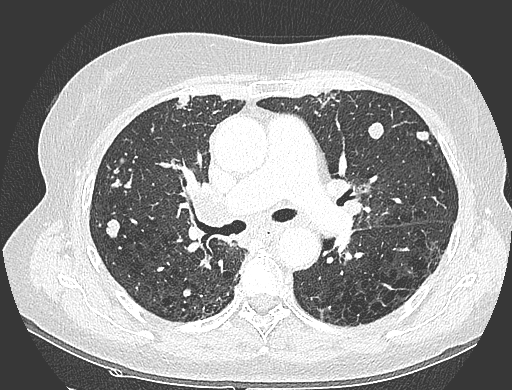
Chest CT, series of seven axial images, cranial to caudal, lung window.
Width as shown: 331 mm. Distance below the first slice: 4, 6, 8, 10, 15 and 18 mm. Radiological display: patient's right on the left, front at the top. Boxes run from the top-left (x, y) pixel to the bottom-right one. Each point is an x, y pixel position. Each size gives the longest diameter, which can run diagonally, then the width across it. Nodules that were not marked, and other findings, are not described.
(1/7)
Eight nodules are seen on this slice. (1) Lung nodule, 12 by 9 mm, in the mid zone of the right lung, close to the pleura, within (106, 219) to (120, 237). (2) 4 mm solid lung nodule in the right lung, at (116, 171). (3) Solid lung nodule, 7 by 5 mm, in the right lung, within (112, 179) to (122, 187). (4) 5 mm solid lung nodule in the right lung, at (122, 160). (5) 8 mm lung nodule in the mid zone of the right lung, anterior, in contact with the chest wall pleura, within (178, 95) to (189, 105). (6) 6 mm lung nodule in the mid zone of the right lung, posterior, away from the chest wall, within (183, 289) to (191, 297). (7) Lung nodule, 11 by 11 mm, in the mid zone of the left lung, anterior, away from the chest wall, within (368, 122) to (384, 138). (8) 10 by 8 mm lung nodule in the left mid lung, anterior, peripheral, within (416, 131) to (429, 140).
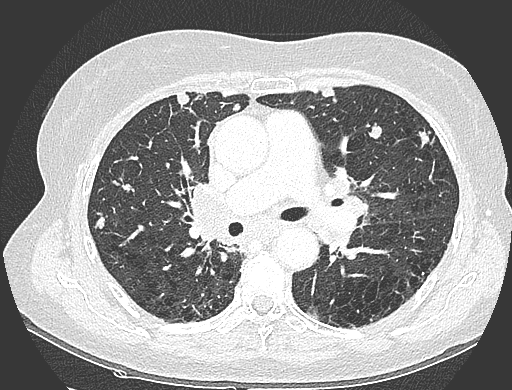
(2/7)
Seven nodules are seen on this slice. (1) Lung nodule, 8 by 6 mm, in the right mid zone, within (97, 217) to (105, 229). (2) 8 mm lung nodule in the mid zone of the right lung, anterior, in contact with the chest wall pleura, within (178, 94) to (189, 105). (3) Lung nodule, 6 by 4 mm, in the right mid lung, anterior, against the mediastinum or hilum, within (233, 103) to (239, 111). (4) Lung nodule, 8 by 6 mm, in the left mid lung, anteriorly, abutting the pleura, within (323, 88) to (335, 97). (5) 8 by 6 mm lung nodule in the mid zone of the left lung, anteriorly, within (371, 126) to (380, 137). (6) 9 by 6 mm lung nodule in the left mid lung, anteriorly, close to the pleura, within (420, 132) to (429, 143). (7) Lung nodule, 3 mm, in the left mid lung, anteriorly, peripheral, at (429, 132).
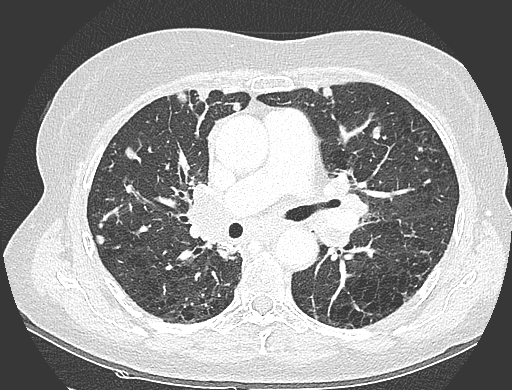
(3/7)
This slice shows seven pulmonary nodules. (1) 6 mm lung nodule in the right mid lung, within (97, 235) to (104, 244). (2) Lung nodule, 9 by 6 mm, in the mid zone of the right lung, anterior, within (126, 146) to (134, 159). (3) Lung nodule, 7 by 5 mm, in the mid zone of the right lung, anterior, within (178, 92) to (186, 102). (4) 10 by 8 mm lung nodule in the mid zone of the right lung, anteriorly, abutting the pleura, within (198, 90) to (210, 101). (5) Lung nodule, 6 mm, in the right mid zone, anteriorly, abutting the mediastinal or hilar structures, within (233, 102) to (240, 110). (6) Lung nodule, 7 mm, in the mid zone of the left lung, anteriorly, within (323, 87) to (332, 97). (7) 9 by 6 mm lung nodule in the left mid zone, anterior, within (373, 125) to (380, 138).
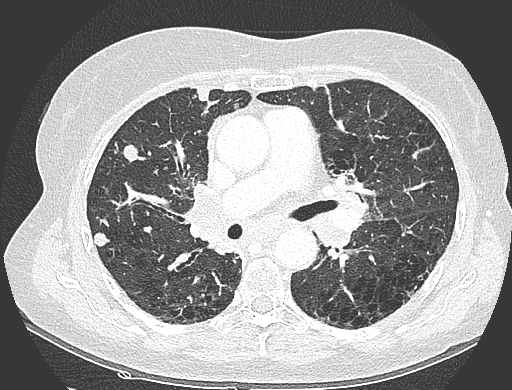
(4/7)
Three nodules are seen on this slice. (1) 10 by 9 mm lung nodule in the right mid lung, abutting the pleura, within (94, 232) to (106, 246). (2) Lung nodule, 11 by 9 mm, in the right mid lung, anteriorly, within (125, 145) to (137, 161). (3) 10 by 9 mm lung nodule in the right mid lung, anterior, against the costal pleura, within (197, 88) to (209, 101).
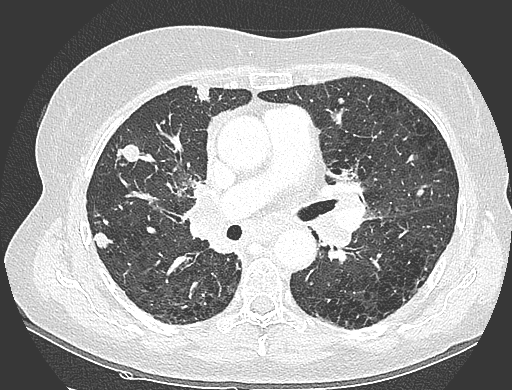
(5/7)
Five nodules are seen on this slice. (1) 12 by 10 mm lung nodule in the right mid zone, abutting the pleura, within (93, 232) to (110, 248). (2) Lung nodule, 14 by 11 mm, in the mid zone of the right lung, anteriorly, subpleural, within (118, 145) to (138, 161). (3) Lung nodule, 11 by 9 mm, in the right mid lung, anteriorly, in contact with the chest wall pleura, within (197, 87) to (209, 101). (4) Lung nodule, 4 mm, in the left mid zone, anteriorly, at (340, 100). (5) Lung nodule, 7 by 5 mm, in the left mid zone, within (416, 189) to (424, 197).
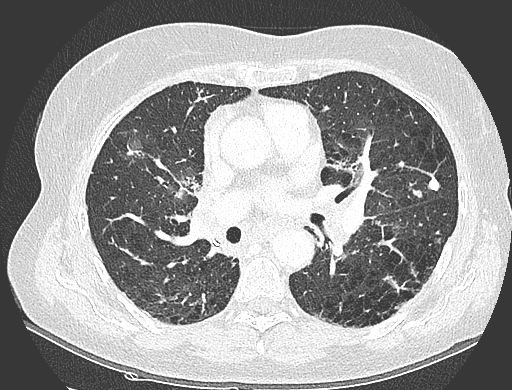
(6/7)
Three nodules are seen on this slice. (1) Lung nodule, 5 mm, in the right mid lung, anterior, within (126, 152) to (133, 156). (2) Lung nodule, 5 mm, in the right mid zone, within (177, 192) to (183, 199). (3) 7 by 5 mm lung nodule in the left mid zone, within (413, 190) to (422, 197).
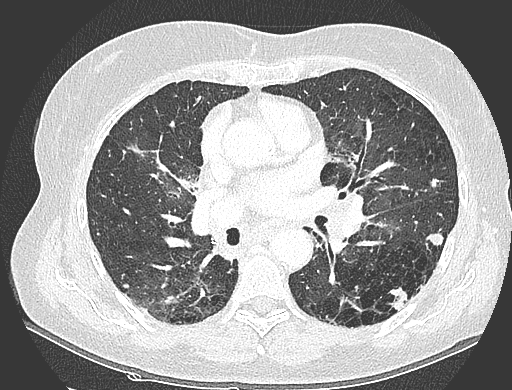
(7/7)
There are four pulmonary nodules on this slice. (1) Lung nodule, 5 mm, in the right mid lung, posterior, close to the pleura, within (124, 283) to (130, 288). (2) 13 by 7 mm lung nodule in the left mid lung, posterior, within (394, 291) to (406, 309). (3) Lung nodule, 4 mm, in the left mid zone, at (434, 184). (4) 9 mm lung nodule in the left mid lung, in contact with the chest wall pleura, within (430, 234) to (443, 244).
IMPRESSION: Multiple pulmonary nodules in both lungs.